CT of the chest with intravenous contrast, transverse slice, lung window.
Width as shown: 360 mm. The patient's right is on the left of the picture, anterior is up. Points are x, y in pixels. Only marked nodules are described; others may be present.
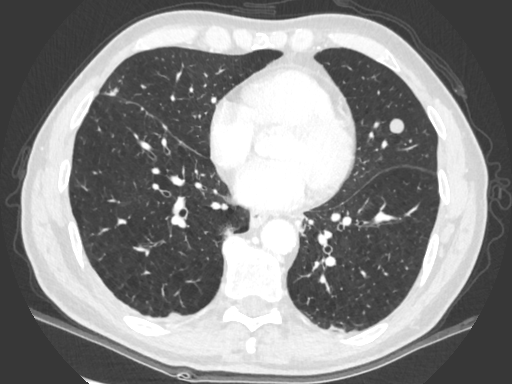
This slice shows a solid lung nodule of about 9 mm in the left lower lung, anterior, away from the chest wall. It is dense throughout, with no ground-glass part. Location on the image: (397, 126).